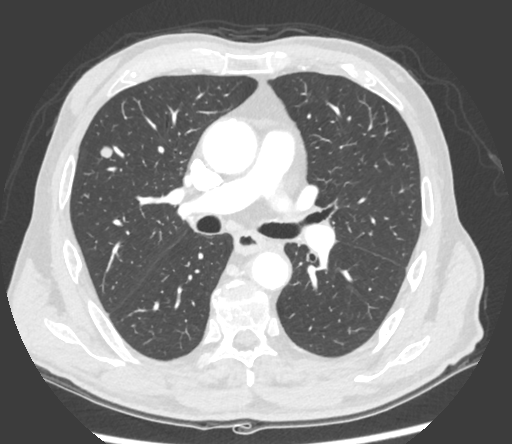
Chest CT, transverse slice, lung window settings.
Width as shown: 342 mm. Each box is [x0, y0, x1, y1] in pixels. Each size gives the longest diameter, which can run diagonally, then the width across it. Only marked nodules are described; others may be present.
FINDINGS: This slice shows a solid nodule of about 0.9 x 0.8 cm in the right mid lung, anteriorly. Location on the image: [100, 146, 112, 158].